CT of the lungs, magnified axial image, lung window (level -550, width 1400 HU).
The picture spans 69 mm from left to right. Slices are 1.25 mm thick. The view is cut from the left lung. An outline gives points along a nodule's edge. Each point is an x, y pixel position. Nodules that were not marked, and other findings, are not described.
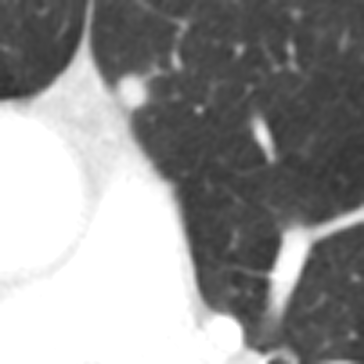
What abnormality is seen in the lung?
Solid nodule in the left lung, against the mediastinum or hilum, about 7 mm.
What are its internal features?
It is dense throughout, with no ground-glass part.
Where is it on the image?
Its outline runs through 128,72 119,95 131,107 145,107 150,91 137,74.